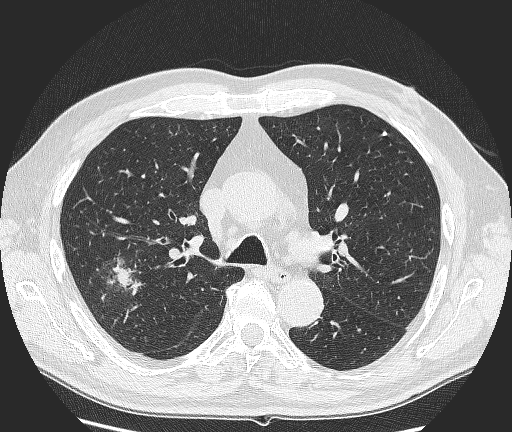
Thoracic CT, axial image, lung window (level -550, width 1400 HU).
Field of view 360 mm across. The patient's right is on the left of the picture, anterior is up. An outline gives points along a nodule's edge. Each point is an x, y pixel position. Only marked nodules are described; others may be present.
FINDINGS: Solid mass in the right upper lobe, about 23 by 13 mm. Outline: (117, 258) (117, 267) (113, 268) (116, 272) (115, 276) (118, 283) (123, 285) (124, 289) (128, 289) (132, 286) (134, 280) (131, 277) (132, 271) (125, 265) (120, 258).